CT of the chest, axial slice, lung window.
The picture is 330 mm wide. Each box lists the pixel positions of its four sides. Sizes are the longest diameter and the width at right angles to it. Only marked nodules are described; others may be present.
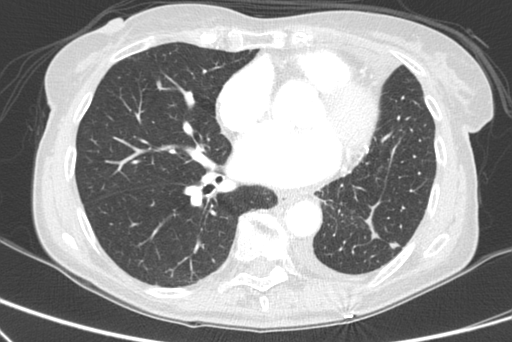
FINDINGS: A solid nodule is seen in the left lung, posterior; it measures about 8 by 6 mm on this slice. It lies within left=389, top=241, right=401, bottom=249.